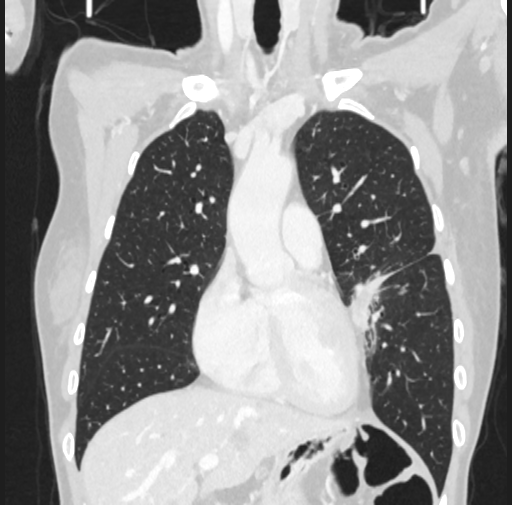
Thoracic CT with intravenous contrast, coronal reformat, lung window (level -450, width 1500 HU).
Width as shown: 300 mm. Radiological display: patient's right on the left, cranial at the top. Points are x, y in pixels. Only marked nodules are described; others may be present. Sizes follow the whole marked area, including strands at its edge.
Description: A solid mass is seen in the left lung; it measures about 5.0 x 1.9 cm on this plane. It is dense throughout, with no ground-glass part. It lies at (360, 311).
Conclusion: Solid mass in the left lung, 5.0 cm.